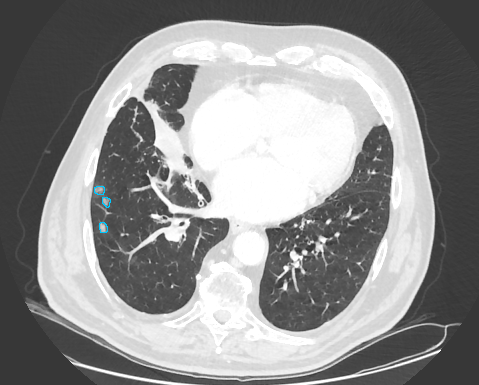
Chest CT, contrast-enhanced, axial slice at the level of the lower lung zones, lung window (level -600, width 1500 HU).
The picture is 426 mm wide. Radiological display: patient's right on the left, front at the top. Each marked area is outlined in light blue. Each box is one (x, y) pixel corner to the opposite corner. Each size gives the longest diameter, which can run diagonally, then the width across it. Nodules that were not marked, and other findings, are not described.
This slice shows three pulmonary nodules. (1) Subsolid nodule, 8 mm, in the right lower zone, within (95, 187) to (103, 193). (2) 8 x 6 mm nodule in the right lower lung, close to the pleura, within (100, 223) to (106, 231). (3) Subsolid nodule, 8 x 6 mm, in the right lower lung, within (103, 198) to (109, 206).